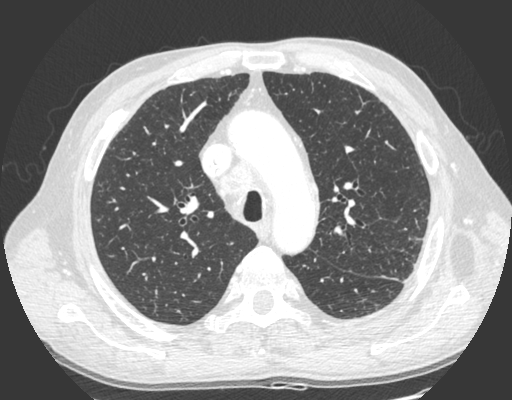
Chest CT, contrast-enhanced, series of seven axial images, cranial to caudal, lung window settings.
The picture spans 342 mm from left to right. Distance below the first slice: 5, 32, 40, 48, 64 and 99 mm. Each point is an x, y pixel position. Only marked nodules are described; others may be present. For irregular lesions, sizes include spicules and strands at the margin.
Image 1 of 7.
No marked nodule on this slice.
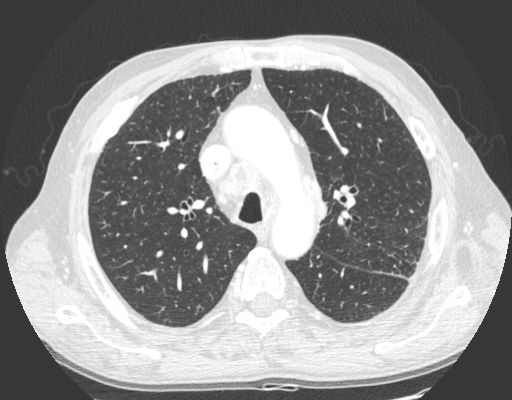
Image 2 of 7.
No nodule is marked on this slice.
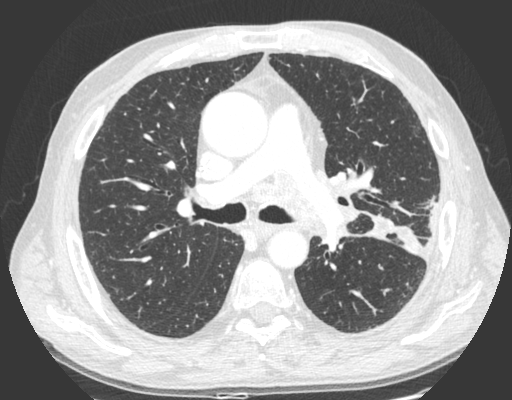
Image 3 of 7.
A solid mass is seen in the left mid zone; it measures about 5.3 x 4.8 cm on this slice. It lies at (382, 226).
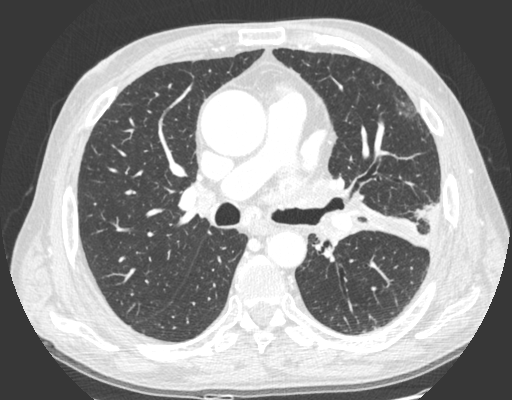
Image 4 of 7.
Solid mass in the left mid zone, about 5.4 x 4.0 cm. It is dense throughout, with no ground-glass part. Location on the image: (401, 227).
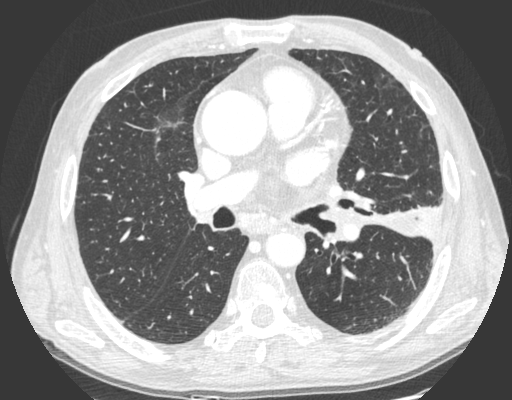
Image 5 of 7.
There is a solid mass in the mid zone of the left lung, measuring about 5.3 x 3.7 cm. Location on the image: (425, 221).
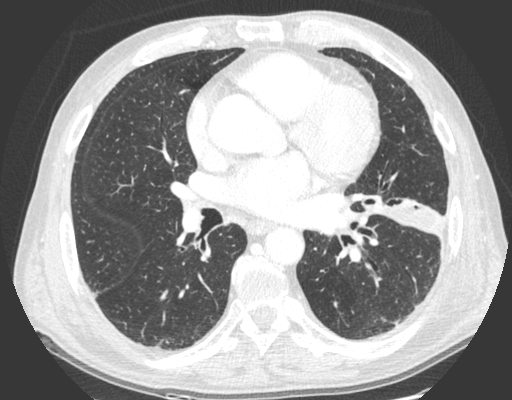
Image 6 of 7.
There is a solid mass in the mid zone of the left lung, measuring about 5.1 x 2.6 cm. Position: (411, 213).
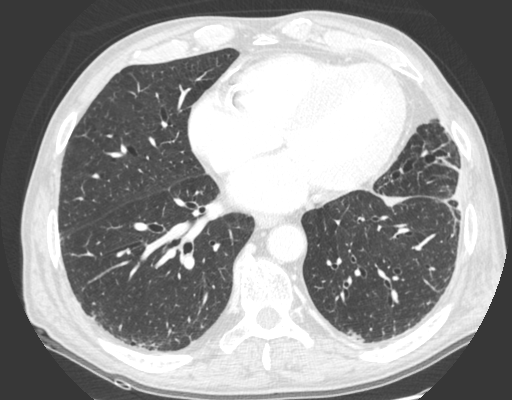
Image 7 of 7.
No marked nodule on this slice.
Summary: Solid mass in the left mid lung, up to 5.4 cm on these images.